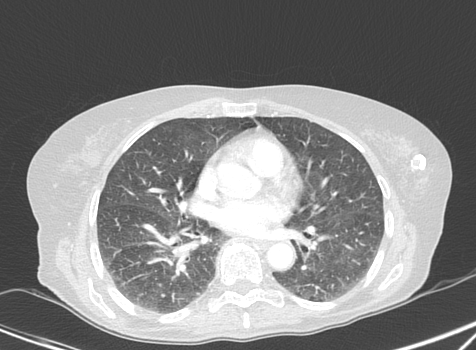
CT of the lungs, contrast-enhanced, transverse slice, lung window settings.
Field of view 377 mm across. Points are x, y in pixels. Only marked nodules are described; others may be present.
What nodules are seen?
Two nodules are seen on this slice. (1) Nodule, 3 mm, in the right lung, posteriorly, at (161, 284). (2) 4 mm nodule in the right lung, posterior, subpleural, at (163, 296).